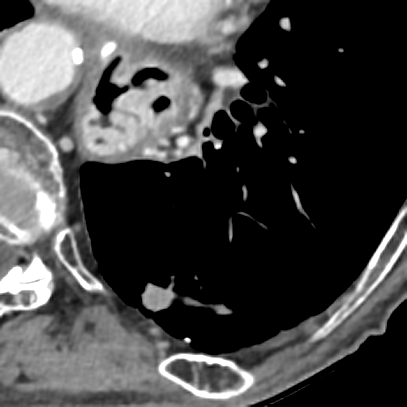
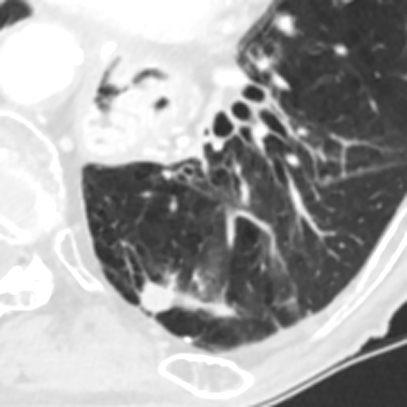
CT of the lungs, enlarged transverse slice, mediastinal window, then lung window.
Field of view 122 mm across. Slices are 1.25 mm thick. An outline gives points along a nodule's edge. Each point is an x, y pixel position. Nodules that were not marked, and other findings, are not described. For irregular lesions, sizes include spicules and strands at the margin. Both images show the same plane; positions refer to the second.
On this image: Irregular mass or group of merging nodules in the lung, about 34 by 14 mm. It is of soft-tissue attenuation, about 70 HU. Its edge follows (134, 290) (146, 311) (202, 309) (213, 318) (241, 317) (234, 304) (226, 306) (227, 287) (212, 301) (177, 294) (179, 272) (164, 272) (166, 287) (148, 281) (140, 293).